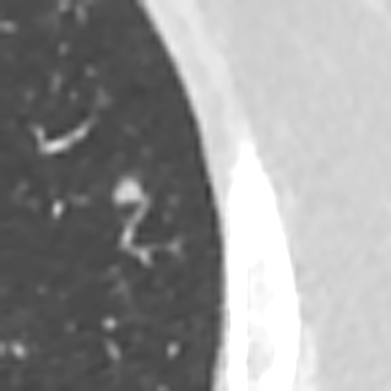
CT of the chest, magnified axial slice, lung window.
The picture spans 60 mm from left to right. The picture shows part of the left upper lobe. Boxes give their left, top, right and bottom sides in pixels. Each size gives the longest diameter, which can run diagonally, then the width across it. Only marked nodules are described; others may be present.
This slice shows a nodule of about 6 mm in the left upper lobe. Its bounding box is left=109, top=176, right=146, bottom=205.